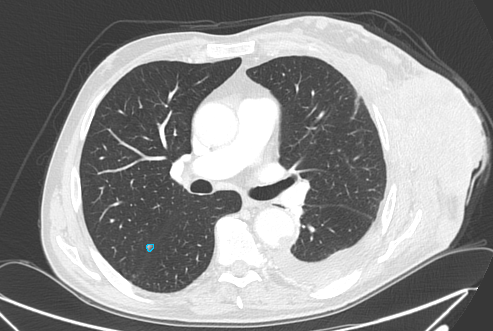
Chest CT, contrast-enhanced, axial image, lung window settings.
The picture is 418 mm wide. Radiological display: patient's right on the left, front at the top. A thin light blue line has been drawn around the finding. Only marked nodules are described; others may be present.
There is a nodule in the right mid lung, posteriorly, measuring about 0.5 x 0.4 cm.